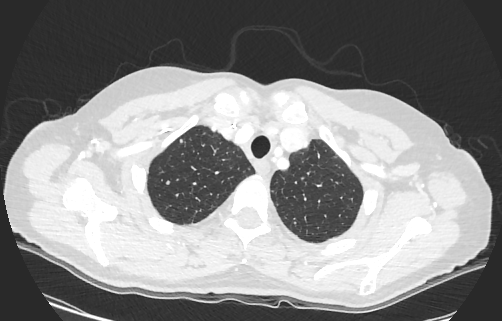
CT of the lungs, transverse slice, lung window.
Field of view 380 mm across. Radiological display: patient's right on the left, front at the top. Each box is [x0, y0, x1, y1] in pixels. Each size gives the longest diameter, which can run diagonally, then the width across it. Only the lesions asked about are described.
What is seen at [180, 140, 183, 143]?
Nodule in the apical zone of the right lung, anteriorly, close to the pleura, about 3 mm. It lies about 2 mm from the chest wall pleura.
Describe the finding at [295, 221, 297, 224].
Nodule in the left apical zone, posteriorly, peripheral, about 3 mm.
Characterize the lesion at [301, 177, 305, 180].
Nodule in the left apical zone, surrounded by aerated lung, about 4 mm.